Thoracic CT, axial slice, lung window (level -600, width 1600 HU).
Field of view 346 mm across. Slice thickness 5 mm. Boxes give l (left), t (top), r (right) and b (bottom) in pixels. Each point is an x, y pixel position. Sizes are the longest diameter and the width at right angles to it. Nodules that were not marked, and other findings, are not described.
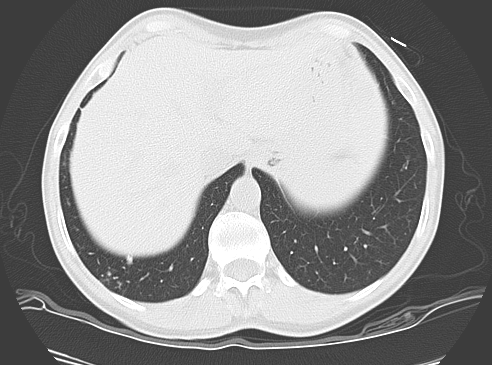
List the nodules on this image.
There are three pulmonary nodules on this slice. (1) Nodule, 5 mm, in the basal zone of the right lung, posteriorly, at (109, 274). (2) 6 by 4 mm nodule in the right basal lung, posteriorly, within l=117, t=281, r=123, b=288. (3) 6 mm nodule in the right basal zone, posteriorly, within l=127, t=257, r=133, b=264.